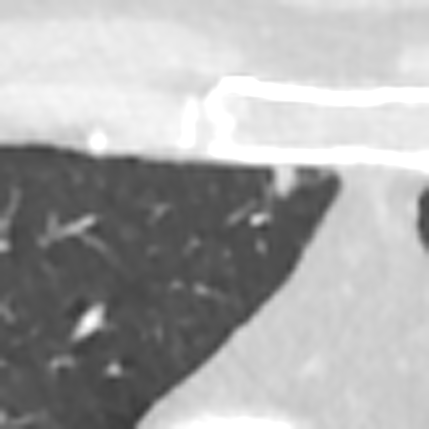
CT of the chest, targeted axial slice, lung window settings.
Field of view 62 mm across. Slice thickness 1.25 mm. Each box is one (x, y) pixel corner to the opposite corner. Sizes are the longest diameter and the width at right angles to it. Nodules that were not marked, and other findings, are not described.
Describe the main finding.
A solid nodule is seen in the lung; it measures about 0.5 x 0.4 cm on this slice.
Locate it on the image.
It lies within (277, 173) to (302, 198).